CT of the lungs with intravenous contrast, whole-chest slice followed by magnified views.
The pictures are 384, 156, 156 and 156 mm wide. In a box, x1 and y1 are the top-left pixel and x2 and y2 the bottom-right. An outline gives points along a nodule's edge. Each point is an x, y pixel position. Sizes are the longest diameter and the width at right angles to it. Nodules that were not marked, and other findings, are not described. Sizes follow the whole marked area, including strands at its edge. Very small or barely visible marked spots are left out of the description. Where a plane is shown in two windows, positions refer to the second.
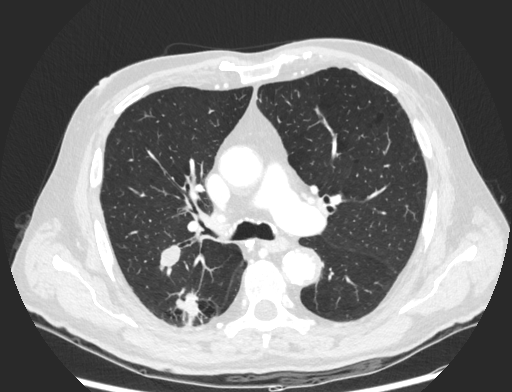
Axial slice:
At least two nodules are seen on this slice. (1) Solid pulmonary nodule, 25 x 15 mm, in the right lung, surrounded by aerated lung, within x1=160 y1=246 x2=180 y2=277. (2) Irregular nodule or cluster of touching nodules, 26 x 20 mm, in the right mid zone, posterior, outline 187,293 184,301 182,299 177,299 175,304 182,312 183,321 187,315 187,326 191,326 194,318 200,312 196,303 198,298 193,293.
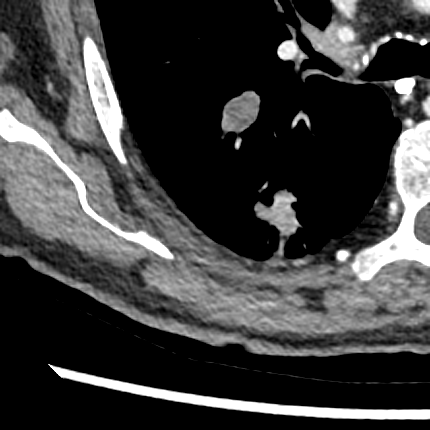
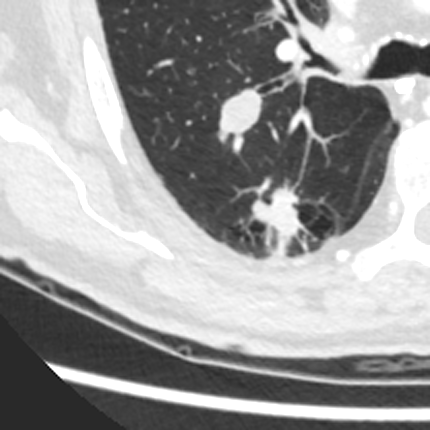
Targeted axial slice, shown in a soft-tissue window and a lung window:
At least two nodules are seen on this slice. (1) Solid pulmonary nodule, 25 x 15 mm, in the right lung, away from the chest wall, within x1=219 y1=91 x2=262 y2=155. (2) 26 x 20 mm cluster of touching nodules or irregular nodule in the right lung, outline 276,188 269,204 255,201 250,211 265,229 267,247 275,235 275,257 284,257 291,240 303,228 295,210 298,198 288,188.
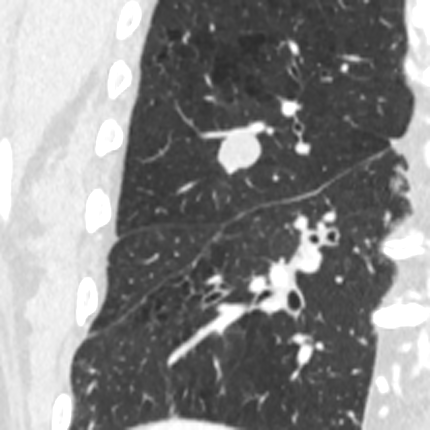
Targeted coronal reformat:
A solid pulmonary nodule is seen in the right lung; it measures about 17 x 15 mm on this plane. Its bounding box is x1=218 y1=132 x2=263 y2=167.
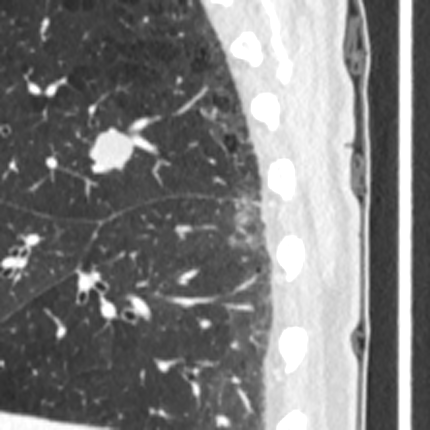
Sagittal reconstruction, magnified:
Solid pulmonary nodule in the right lung, about 22 x 15 mm. It lies within x1=91 y1=132 x2=150 y2=170.
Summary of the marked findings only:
Multiple pulmonary nodules in the right lung.